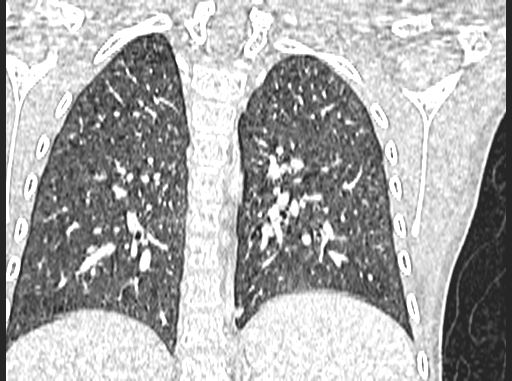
CT of the lungs with intravenous contrast, coronal reformatted image, lung window settings.
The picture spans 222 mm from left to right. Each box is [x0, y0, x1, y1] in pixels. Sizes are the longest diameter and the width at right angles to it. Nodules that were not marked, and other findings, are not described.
Description: A nodule is seen in the lung; it measures about 4 mm on this plane. Its bounding box is [235, 309, 242, 316].
Conclusion: 4 mm nodule in the lung.